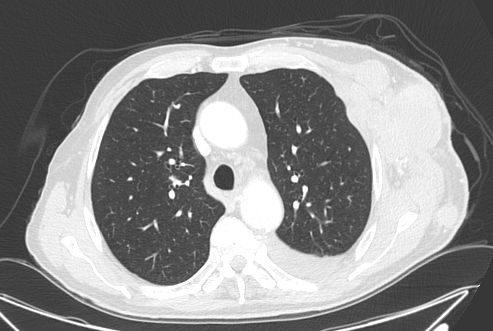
Thoracic CT, contrast-enhanced, series of six axial images, cranial to caudal, lung window settings.
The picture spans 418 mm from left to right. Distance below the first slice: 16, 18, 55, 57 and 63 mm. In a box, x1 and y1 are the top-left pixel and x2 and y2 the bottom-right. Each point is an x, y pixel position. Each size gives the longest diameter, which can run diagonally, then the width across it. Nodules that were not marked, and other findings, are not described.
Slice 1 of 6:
A solid lesion is seen in the right upper lobe; it measures about 9 x 7 mm on this slice. It lies within x1=169 y1=176 x2=178 y2=186.
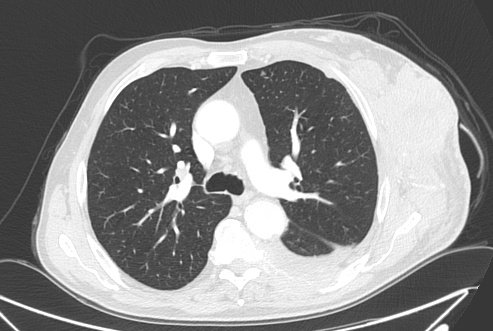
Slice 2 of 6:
A nodule is seen in the left lung, anterior, peripheral; it measures about 6 x 4 mm on this slice. Its bounding box is x1=260 y1=71 x2=266 y2=76.
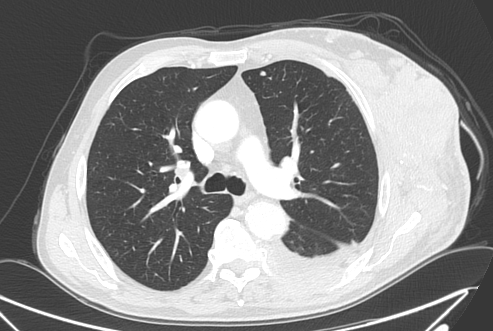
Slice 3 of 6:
This slice shows a nodule of about 6 mm in the left lung, anteriorly, close to the pleura. Location on the image: x1=260 y1=71 x2=266 y2=76.
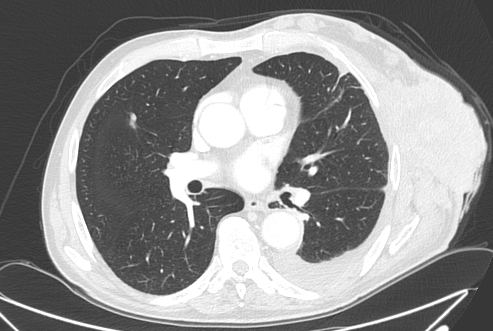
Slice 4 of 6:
There is a nodule in the right mid zone, anterior, surrounded by aerated lung, measuring about 13 x 8 mm. Position: x1=129 y1=113 x2=136 y2=127.
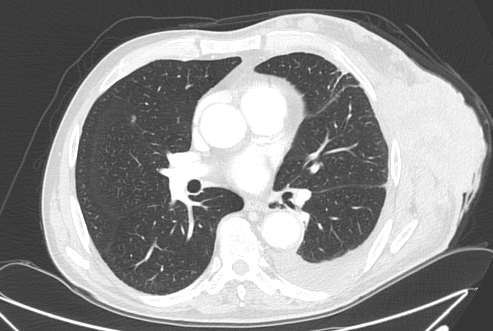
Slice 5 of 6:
Nodule in the right mid zone, anteriorly, about 6 x 4 mm. Location on the image: (134, 117).
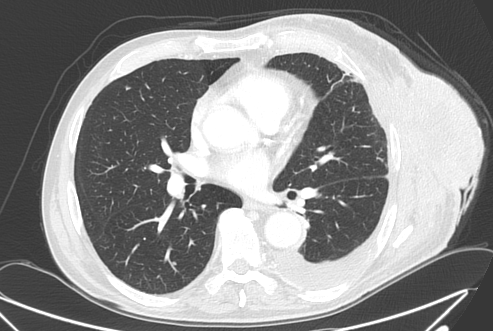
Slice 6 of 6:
This slice shows two pulmonary nodules. (1) 4 mm nodule in the right mid zone, anterior, at (128, 88). (2) 4 mm nodule in the right mid lung, posterior, away from the chest wall, at (174, 263).
Conclusion: Multiple pulmonary nodules in both lungs.